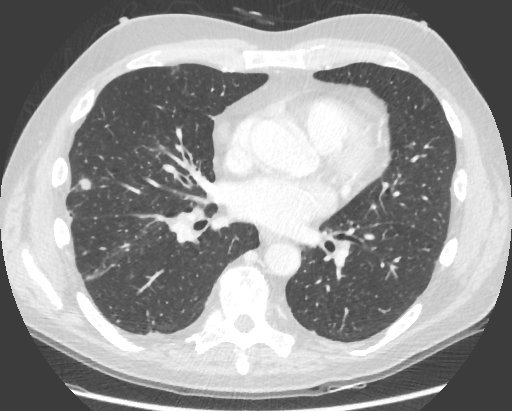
Thoracic CT, axial slice, lung window settings.
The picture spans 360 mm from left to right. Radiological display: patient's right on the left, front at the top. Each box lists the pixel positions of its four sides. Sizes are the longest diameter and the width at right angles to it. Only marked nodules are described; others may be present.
Description: There is a solid nodule in the right lung, close to the pleura, measuring about 1.1 x 0.8 cm. Its bounding box is left=79, top=179, right=92, bottom=190.